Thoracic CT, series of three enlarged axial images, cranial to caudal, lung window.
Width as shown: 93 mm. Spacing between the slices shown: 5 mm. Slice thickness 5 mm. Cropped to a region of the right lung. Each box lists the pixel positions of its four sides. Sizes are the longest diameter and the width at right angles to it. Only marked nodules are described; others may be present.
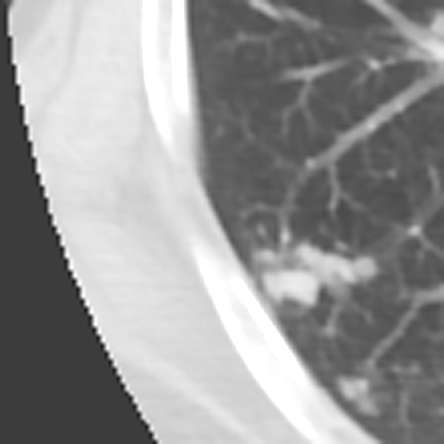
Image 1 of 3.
There are three pulmonary nodules on this slice. (1) 13 x 9 mm solid pulmonary nodule in the right lung, abutting the pleura, within left=262, top=270, right=322, bottom=306. (2) Pulmonary nodule, 9 x 6 mm, in the right lung, within left=339, top=377, right=374, bottom=411. (3) 4 mm pulmonary nodule in the right lung, away from the chest wall, within left=359, top=262, right=378, bottom=278.
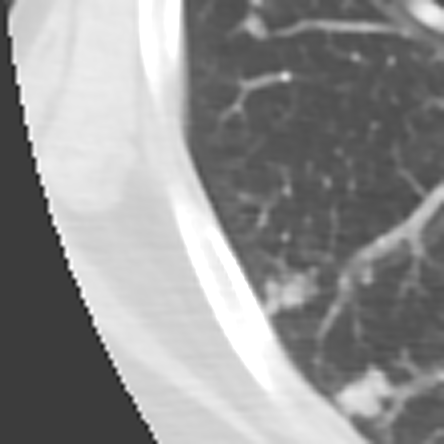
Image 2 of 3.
This slice shows three pulmonary nodules. (1) Pulmonary nodule, 5 mm, in the right lung, within left=246, top=20, right=269, bottom=39. (2) 12 x 8 mm solid pulmonary nodule in the right lung, within left=266, top=279, right=318, bottom=314. (3) Pulmonary nodule, 12 x 10 mm, in the right lung, against the costal pleura, within left=339, top=371, right=391, bottom=419.
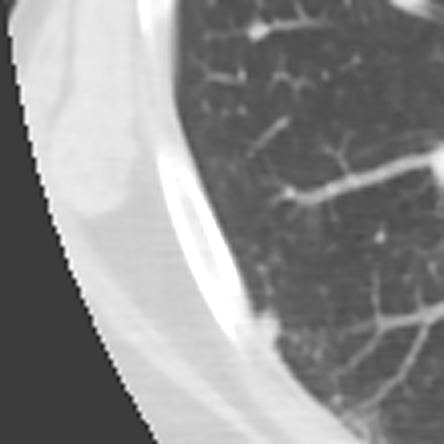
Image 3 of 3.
Solid pulmonary nodule in the right lung, about 7 x 4 mm. Its bounding box is left=262, top=311, right=286, bottom=341.
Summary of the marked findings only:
Multiple pulmonary nodules in the right lung.